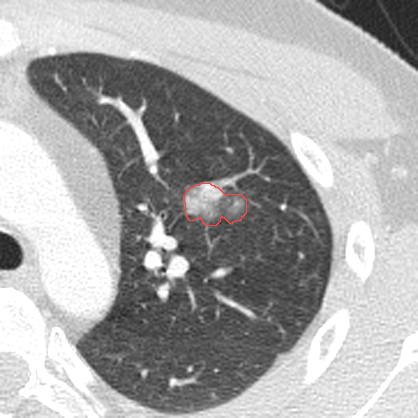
CT of the lungs, axial slice, magnified, lung window (level -500, width 1500 HU).
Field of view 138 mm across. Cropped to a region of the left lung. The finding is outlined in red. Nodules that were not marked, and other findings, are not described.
{"findings": "A solid lung nodule is seen in the left lung; it measures about 20 by 12 mm on this slice.", "impression": "Left lung: solid lung nodule, 20 mm."}